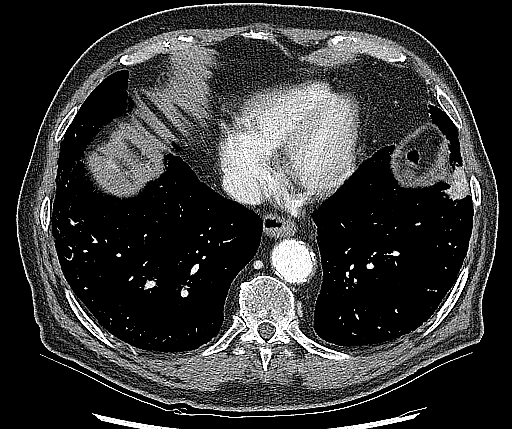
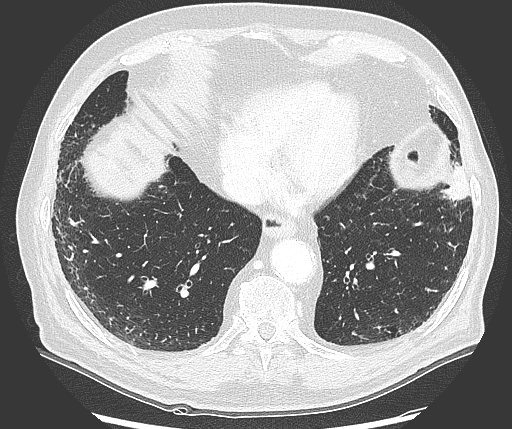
CT of the chest, axial slice through the lower lungs, mediastinal window, then lung window.
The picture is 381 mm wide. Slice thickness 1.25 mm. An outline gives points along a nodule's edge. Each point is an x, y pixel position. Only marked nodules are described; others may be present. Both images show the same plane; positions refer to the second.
FINDINGS: There is a solid nodule in the left lower zone, measuring about 28 by 23 mm. It is of uniform soft-tissue density and hides the vessels within it. It is of soft-tissue attenuation, about 80 HU. Outline: 455,164 451,171 443,180 450,187 440,192 445,198 452,200 459,200 469,196 470,191 462,167 459,164.
IMPRESSION: Solid nodule in the lower zone of the left lung, 28 mm.